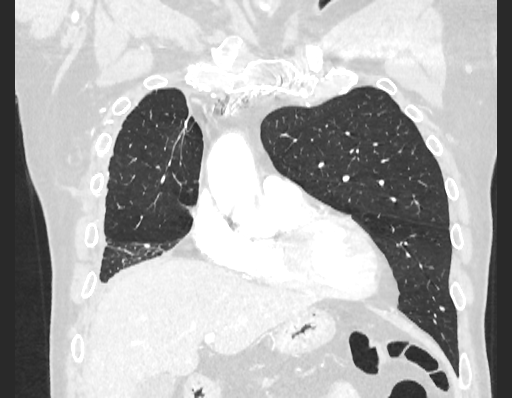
CT of the chest, coronal reconstruction, lung window settings.
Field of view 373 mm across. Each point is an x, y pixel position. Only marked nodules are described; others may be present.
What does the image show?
Pulmonary nodule in the left lower lung, about 0.4 x 0.3 cm.
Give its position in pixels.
Position: (442, 308).